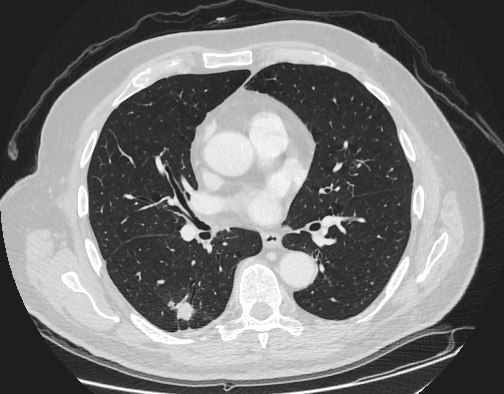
Thoracic CT, transverse slice, lung window settings.
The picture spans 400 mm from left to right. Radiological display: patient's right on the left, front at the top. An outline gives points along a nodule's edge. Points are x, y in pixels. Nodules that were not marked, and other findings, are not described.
On this image: This slice shows a solid nodule of about 1.4 x 1.3 cm in the right mid lung, posterior. It is larger on the slices above. Its outline runs through (185, 303) (181, 306) (178, 317) (181, 317) (185, 320) (189, 320) (191, 317) (192, 308) (188, 303).